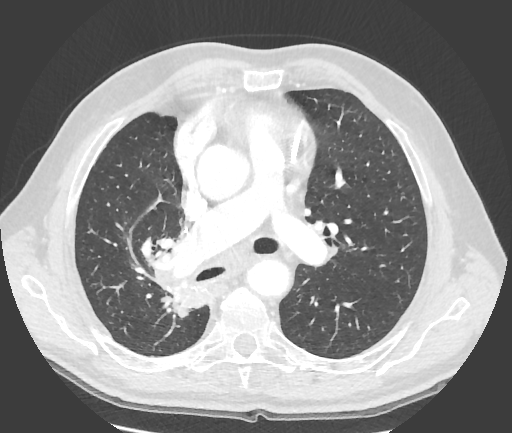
Thoracic CT, contrast-enhanced, axial image at the level of the middle lung zones, lung window.
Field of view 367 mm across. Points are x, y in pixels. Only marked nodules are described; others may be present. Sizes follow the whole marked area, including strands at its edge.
Description: There is a solid mass in the right mid lung, posterior, measuring about 2.6 x 1.8 cm. Position: (187, 298).